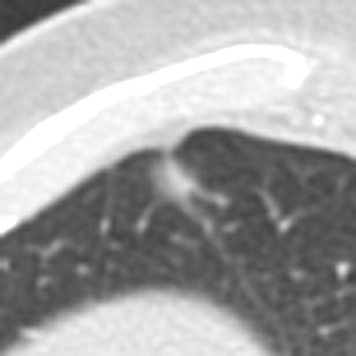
CT of the chest, series of five magnified axial images, cranial to caudal, lung window (level -600, width 1600 HU).
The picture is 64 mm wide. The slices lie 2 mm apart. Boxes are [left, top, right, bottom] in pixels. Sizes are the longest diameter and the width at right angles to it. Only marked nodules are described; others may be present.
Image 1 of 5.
Solid nodule in the lung, about 0.9 x 0.7 cm. This slice passes near its upper edge. It lies within [150, 162, 193, 207].
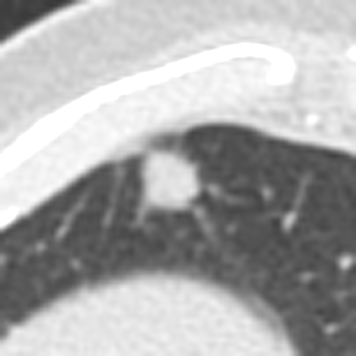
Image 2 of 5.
Solid nodule in the lung, about 1.2 x 1.2 cm. Position: [139, 153, 198, 207].
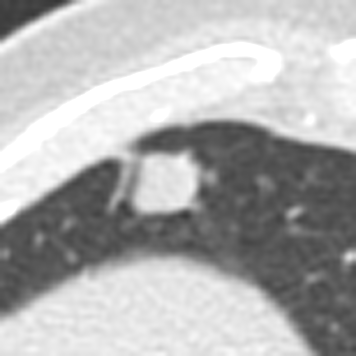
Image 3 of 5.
This slice shows a solid nodule of about 1.4 x 1.2 cm in the lung. Its bounding box is [134, 153, 202, 216].
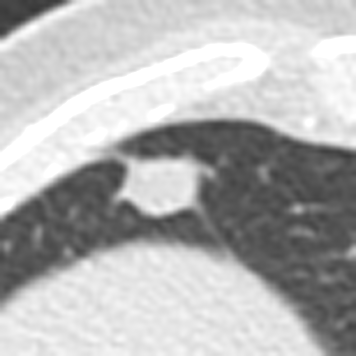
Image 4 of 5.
A solid nodule is seen in the lung; it measures about 1.5 x 1.2 cm on this slice. Position: [122, 157, 198, 221].
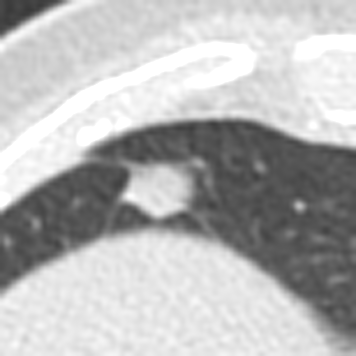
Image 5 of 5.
This slice shows a solid nodule of about 1.4 x 1.1 cm in the lung. It is dense throughout, with no ground-glass part. Its bounding box is [122, 162, 198, 221].
Conclusion: Solid nodule in the lung. It has a volume of about 1 mL and a craniocaudal extent of 10 mm.